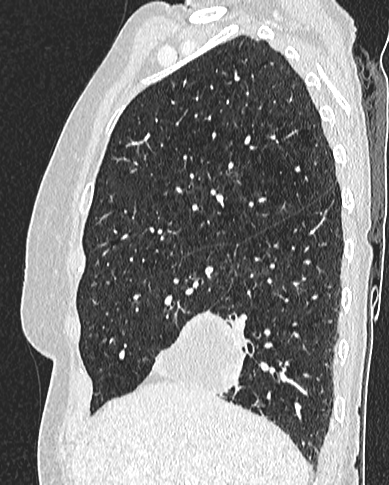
CT of the lungs, contrast-enhanced, sagittal reformat, lung window.
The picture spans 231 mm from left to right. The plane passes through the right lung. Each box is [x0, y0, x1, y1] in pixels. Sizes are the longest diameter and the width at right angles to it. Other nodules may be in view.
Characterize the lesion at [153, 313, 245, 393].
Solid mass in the lower zone of the right lung, about 5.8 x 4.9 cm. It is dense throughout, with no ground-glass part.